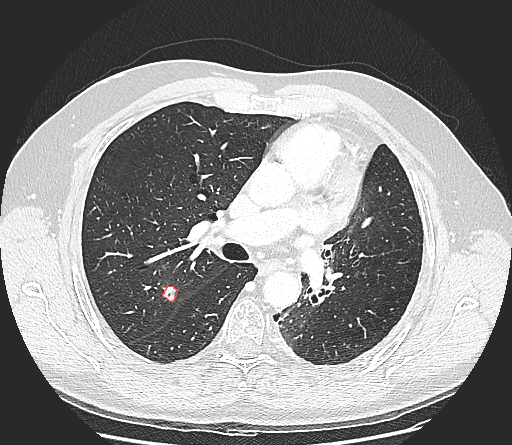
CT of the chest, contrast-enhanced, axial image, lung window.
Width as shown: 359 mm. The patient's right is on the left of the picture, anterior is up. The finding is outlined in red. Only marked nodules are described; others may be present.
- Findings: A solid nodule is seen in the right mid lung, posteriorly, away from the chest wall; it measures about 10 x 10 mm on this slice.
- Impression: 10 mm solid nodule in the mid zone of the right lung.